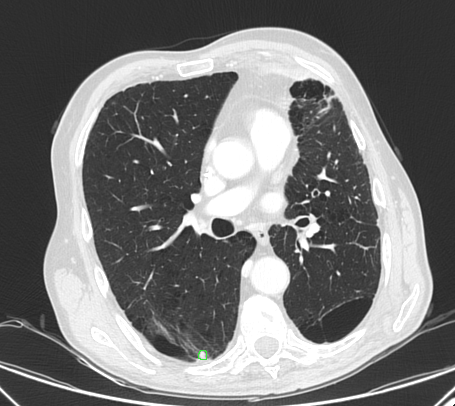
Chest CT, contrast-enhanced, transverse slice, lung window (level -550, width 1400 HU).
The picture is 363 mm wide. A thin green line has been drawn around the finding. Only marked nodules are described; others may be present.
There is a nodule in the mid zone of the right lung, posterior, against the costal pleura, measuring about 6 mm.